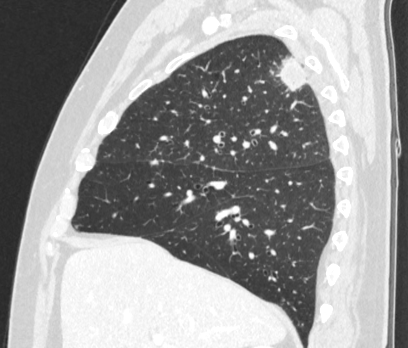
Thoracic CT, contrast-enhanced, sagittal reconstruction, lung window (level -550, width 1400 HU).
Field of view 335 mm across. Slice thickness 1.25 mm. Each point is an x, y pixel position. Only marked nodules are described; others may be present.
There is a solid nodule in the upper zone, posterior, measuring about 30 by 22 mm. It lies at (292, 74).